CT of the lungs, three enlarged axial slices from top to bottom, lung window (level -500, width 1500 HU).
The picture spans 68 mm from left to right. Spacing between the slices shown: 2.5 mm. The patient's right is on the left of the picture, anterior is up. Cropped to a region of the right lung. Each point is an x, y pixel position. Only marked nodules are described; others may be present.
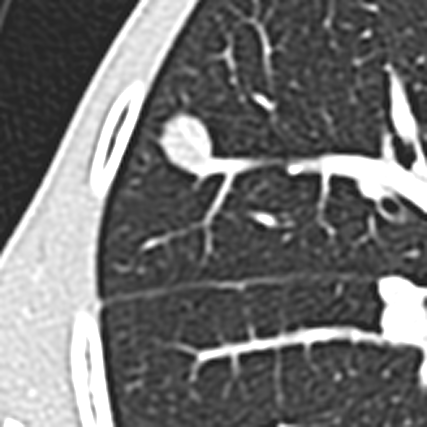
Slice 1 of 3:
There is a solid lung nodule in the right lung, subpleural, measuring about 10 by 8 mm. Location on the image: (185, 138).
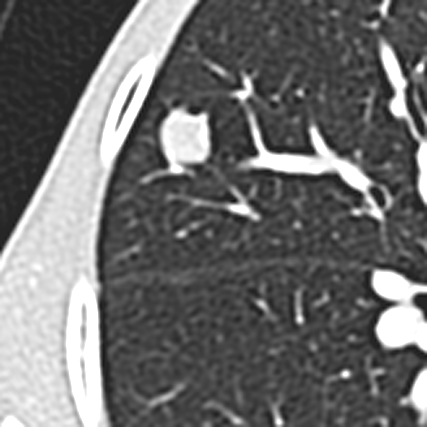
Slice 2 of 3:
About 9 mm here. It is of uniform soft-tissue density and hides the vessels within it. Location on the image: (186, 138).
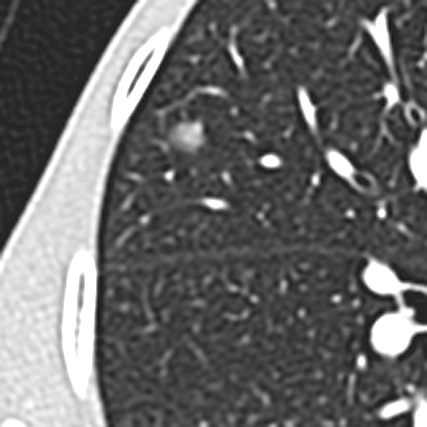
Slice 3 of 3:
At this level it is about 6 by 4 mm. This slice passes near its lower edge. Position: (189, 140).
Summary: Solid lung nodule in the right lung. It is 10 by 8 mm at its widest and spans 8 mm craniocaudally.